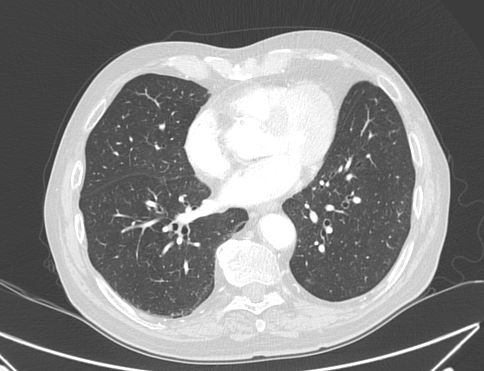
CT of the chest, series of six axial images, cranial to caudal, lung window (level -600, width 1600 HU).
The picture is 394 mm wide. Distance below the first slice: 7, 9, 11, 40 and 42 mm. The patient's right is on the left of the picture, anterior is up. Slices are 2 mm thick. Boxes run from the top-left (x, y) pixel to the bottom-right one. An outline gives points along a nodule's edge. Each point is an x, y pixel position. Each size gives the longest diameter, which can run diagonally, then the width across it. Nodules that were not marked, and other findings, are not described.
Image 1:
No nodule is recorded at this level.
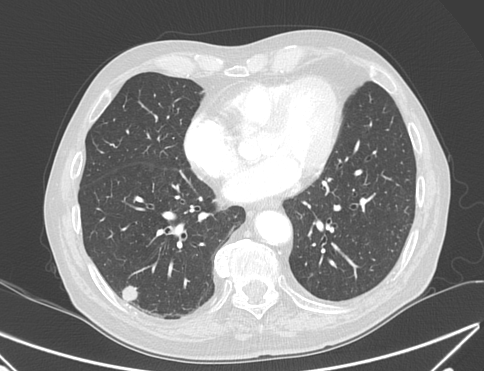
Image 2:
Solid nodule in the right lower lobe, posteriorly, about 1.2 x 1.1 cm. Position: (124, 287) to (136, 300).
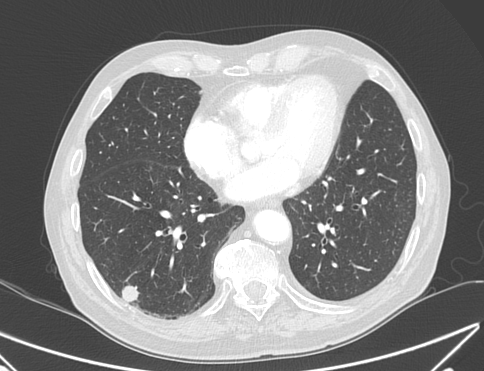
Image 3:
This slice shows a solid nodule of about 1.3 x 1.2 cm in the right lower lobe, posteriorly. Outline: 126,288 124,291 123,298 127,301 134,300 138,295 137,292 133,288.
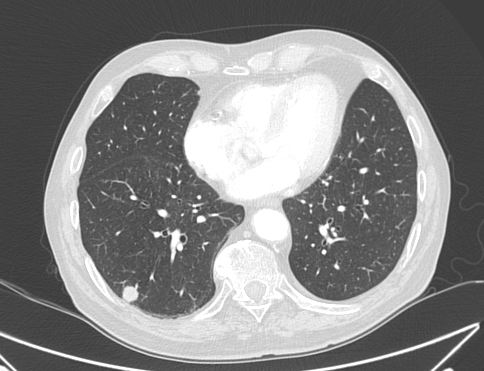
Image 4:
There is a solid nodule in the right lower lobe, posteriorly, measuring about 1.2 x 1.2 cm. Position: (124, 288) to (137, 301).
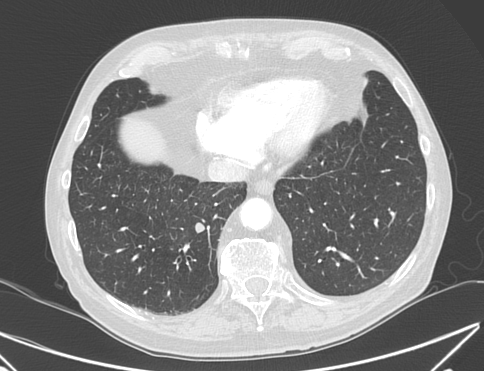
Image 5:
This slice shows a rounded solid nodule of about 0.8 x 0.7 cm in the right lower lobe, away from the chest wall. Location on the image: (195, 224) to (203, 232).
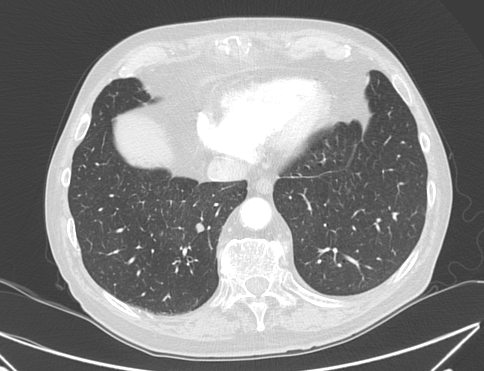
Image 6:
There is a solid nodule in the right lower lobe, measuring about 0.6 x 0.6 cm. Location on the image: (200, 227).
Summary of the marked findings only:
Two nodules are seen on these slices in the right lung.